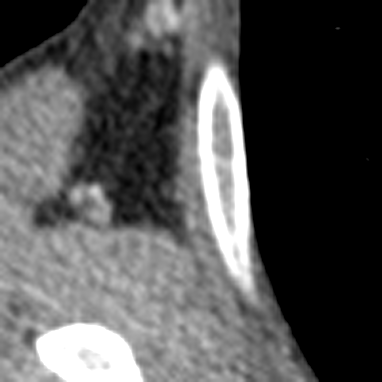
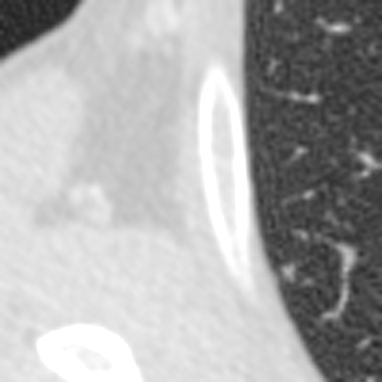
CT of the lungs, one nodule in several planes.
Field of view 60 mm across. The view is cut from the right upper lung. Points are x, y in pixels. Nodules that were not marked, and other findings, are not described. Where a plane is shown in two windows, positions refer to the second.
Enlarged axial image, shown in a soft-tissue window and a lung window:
There is a nodule in the right upper zone, measuring about 0.3 x 0.2 cm. Position: (291, 272).
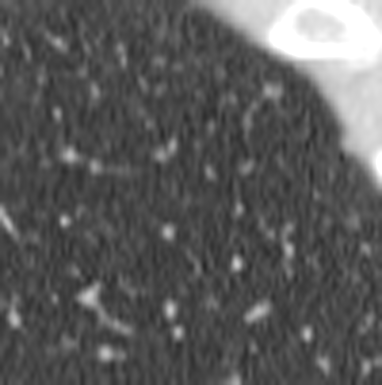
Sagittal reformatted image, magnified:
This plane shows a nodule of about 0.3 x 0.2 cm in the right upper zone. It lies at (271, 89).
IMPRESSION: Nodule in the right upper zone. It measures 0.3 x 0.2 cm on its widest slice and 2 mm from top to bottom, volume about 11 mm³.